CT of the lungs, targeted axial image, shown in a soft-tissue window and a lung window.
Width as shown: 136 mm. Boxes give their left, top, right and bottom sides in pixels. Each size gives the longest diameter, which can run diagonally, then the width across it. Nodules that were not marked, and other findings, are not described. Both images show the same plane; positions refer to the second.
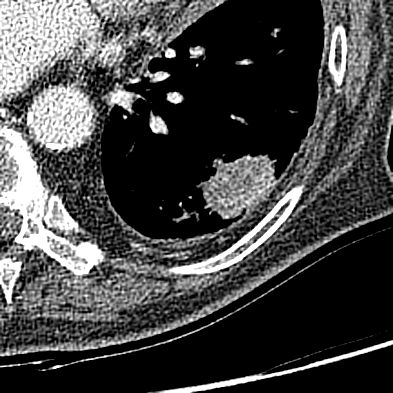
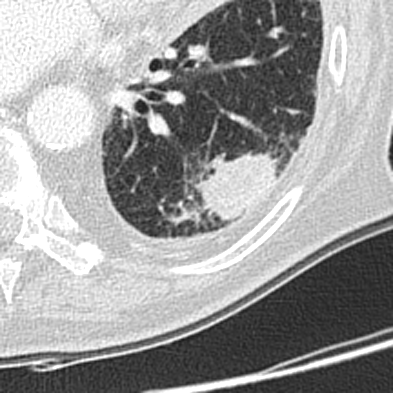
FINDINGS: There is a solid nodule in the lung, in contact with the chest wall pleura, measuring about 29 by 19 mm. It is of uniform soft-tissue density and hides the vessels within it. On the soft-tissue window it remains visible, about 60 HU. Location on the image: left=197, top=153, right=276, bottom=217.
IMPRESSION: 29 mm solid nodule in the lung.